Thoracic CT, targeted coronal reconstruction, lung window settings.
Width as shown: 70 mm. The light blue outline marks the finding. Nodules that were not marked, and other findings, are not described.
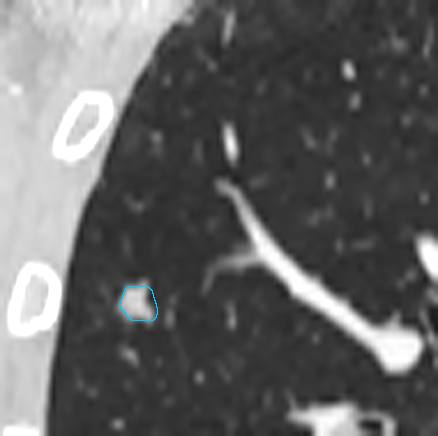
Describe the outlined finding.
There is a nodule in the lung, measuring about 6 mm.